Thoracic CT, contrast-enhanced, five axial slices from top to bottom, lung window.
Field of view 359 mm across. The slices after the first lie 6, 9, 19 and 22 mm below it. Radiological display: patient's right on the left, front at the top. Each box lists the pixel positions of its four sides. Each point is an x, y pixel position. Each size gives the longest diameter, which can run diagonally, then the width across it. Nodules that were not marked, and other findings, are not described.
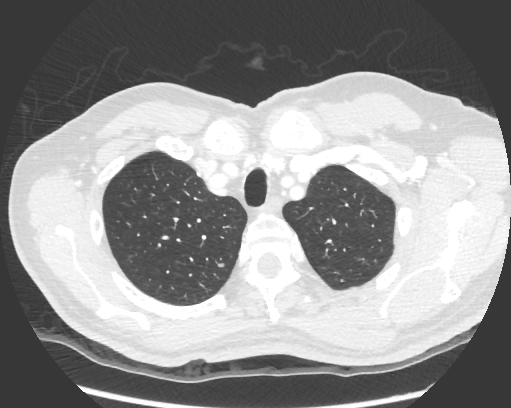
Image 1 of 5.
There is a nodule in the upper zone of the left lung, posterior, peripheral, measuring about 3 mm. Position: (340, 280).
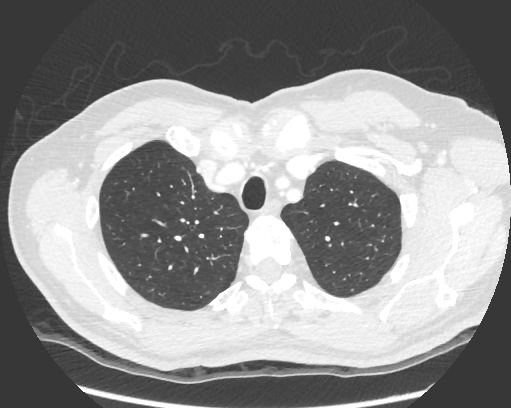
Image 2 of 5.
This slice shows a nodule of about 3 mm in the left upper zone, posterior, subpleural. It lies about 2 mm from the chest wall pleura. Position: (352, 290).
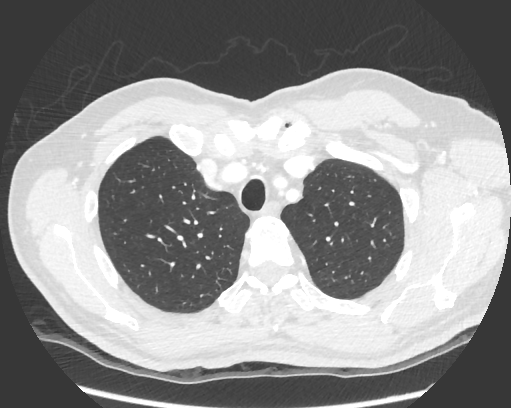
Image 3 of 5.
At least two nodules are seen on this slice. (1) Irregular nodule or cluster of touching nodules, 3 mm, in the left upper lung, anterior, subpleural, within left=348, top=176, right=354, bottom=178. (2) Nodule, 3 mm, in the left upper zone, anterior, peripheral, at (375, 180).
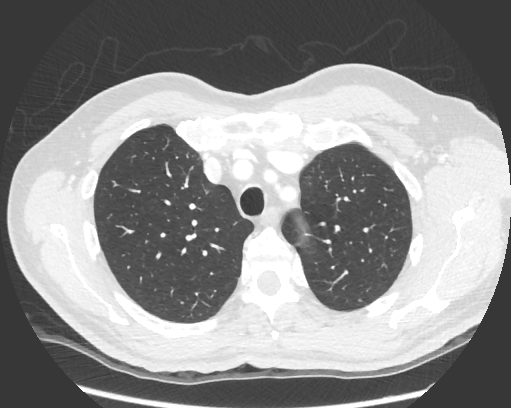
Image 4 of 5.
A nodule is seen in the left upper lung, posterior; it measures about 3 mm on this slice. It is larger on the slices below. It lies at (359, 300).
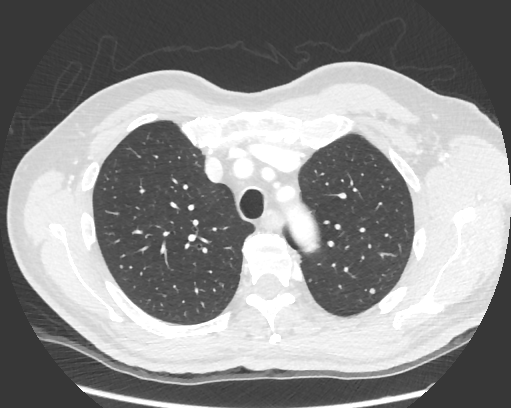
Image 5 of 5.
Two nodules are seen on this slice. (1) 4 mm nodule in the upper zone of the left lung, posterior, at (311, 280). (2) 5 mm nodule in the left upper lung, posteriorly, close to the pleura, within left=369, top=288, right=375, bottom=294.
Impression: Multiple pulmonary nodules in the left lung.